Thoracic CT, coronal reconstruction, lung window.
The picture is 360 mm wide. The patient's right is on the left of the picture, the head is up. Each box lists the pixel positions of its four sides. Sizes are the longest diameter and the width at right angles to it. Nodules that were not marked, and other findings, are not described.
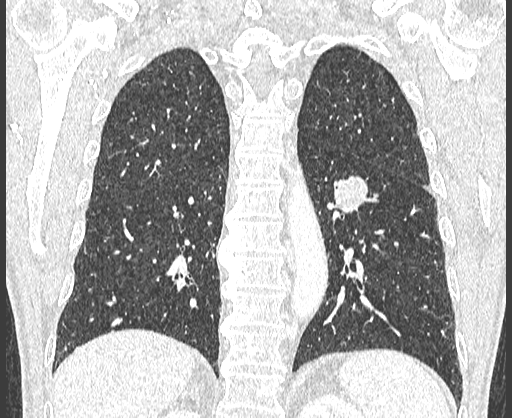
- Findings: Solid nodule in the left mid lung, about 26 x 24 mm.
- Position: Its bounding box is left=334, top=176, right=367, bottom=207.
- Impression: Solid nodule in the left mid lung, 26 mm.